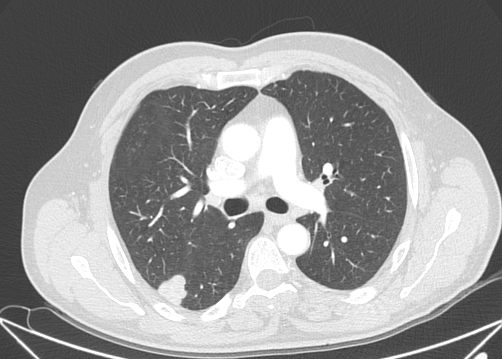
Thoracic CT, contrast-enhanced, axial slice at the level of the middle lung zones, lung window (level -600, width 1600 HU).
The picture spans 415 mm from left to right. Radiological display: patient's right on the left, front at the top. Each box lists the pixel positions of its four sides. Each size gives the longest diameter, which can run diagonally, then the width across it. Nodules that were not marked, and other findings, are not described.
Findings: There is a solid nodule in the mid zone of the right lung, posteriorly, in contact with the chest wall pleura, measuring about 2.5 x 2.4 cm. It lies within left=158, top=275, right=186, bottom=305.
IMPRESSION: Right mid lung: solid nodule, 2.5 cm.